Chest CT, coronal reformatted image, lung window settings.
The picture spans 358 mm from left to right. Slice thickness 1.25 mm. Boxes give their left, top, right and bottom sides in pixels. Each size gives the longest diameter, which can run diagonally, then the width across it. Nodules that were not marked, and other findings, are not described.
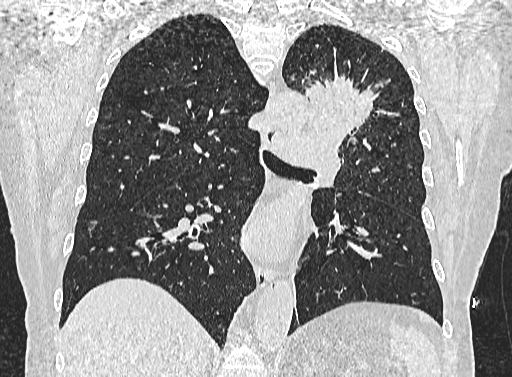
FINDINGS: A solid lung mass is seen in the upper zone of the left lung; it measures about 53 x 44 mm on this plane. It lies within left=306, top=79, right=375, bottom=140.